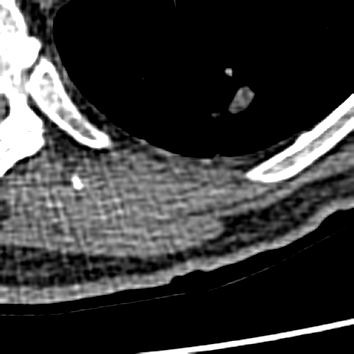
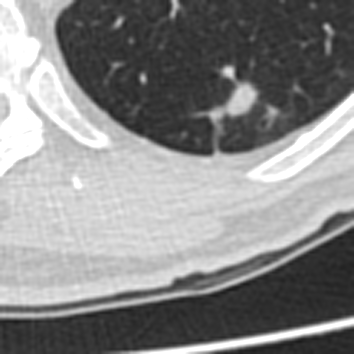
CT of the lungs, targeted transverse slice, shown in a soft-tissue window and a lung window.
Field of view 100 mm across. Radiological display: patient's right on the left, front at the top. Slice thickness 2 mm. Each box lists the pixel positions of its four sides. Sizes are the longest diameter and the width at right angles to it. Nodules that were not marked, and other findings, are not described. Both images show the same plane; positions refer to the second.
A solid nodule is seen in the lung, peripheral; it measures about 16 by 9 mm on this slice. It lies about 9 mm from the chest wall pleura. Its bounding box is left=210, top=81, right=258, bottom=123.